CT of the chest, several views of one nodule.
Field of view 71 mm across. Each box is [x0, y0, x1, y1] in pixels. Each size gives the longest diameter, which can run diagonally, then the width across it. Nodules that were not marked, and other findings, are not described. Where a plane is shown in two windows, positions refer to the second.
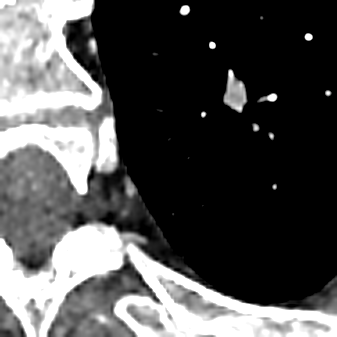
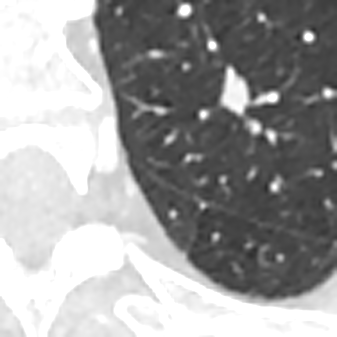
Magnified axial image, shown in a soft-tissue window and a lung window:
A solid nodule is seen in the lung, surrounded by aerated lung; it measures about 10 x 6 mm on this slice. It is dense throughout, with no ground-glass part. It lies within [223, 69, 250, 116].
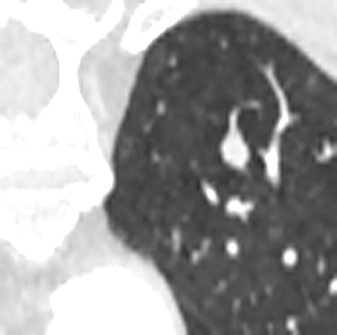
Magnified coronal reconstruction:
There is a solid nodule in the lung, measuring about 8 x 5 mm. Location on the image: [223, 132, 249, 167].
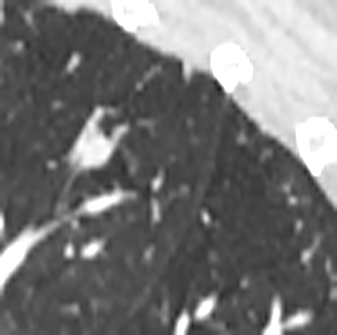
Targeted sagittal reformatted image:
A solid nodule is seen in the lung; it measures about 10 x 8 mm on this plane. Its bounding box is [72, 132, 113, 167].
Conclusion: Solid nodule in the lung. It measures 10 x 6 mm on its widest slice and 8 mm from top to bottom, volume about 220 mm³.